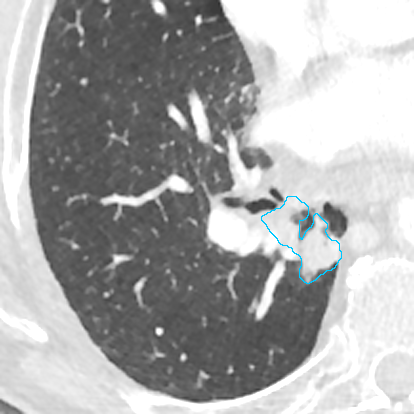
Thoracic CT, transverse slice, magnified, lung window settings.
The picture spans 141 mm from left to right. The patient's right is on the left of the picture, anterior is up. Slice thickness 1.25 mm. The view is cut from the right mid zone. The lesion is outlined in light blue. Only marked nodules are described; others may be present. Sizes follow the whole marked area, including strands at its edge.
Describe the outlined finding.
Irregular solid mass in the right mid zone, against the mediastinum or hilum, about 2.9 x 2.3 cm.
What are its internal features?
It is of uniform soft-tissue density and hides the vessels within it.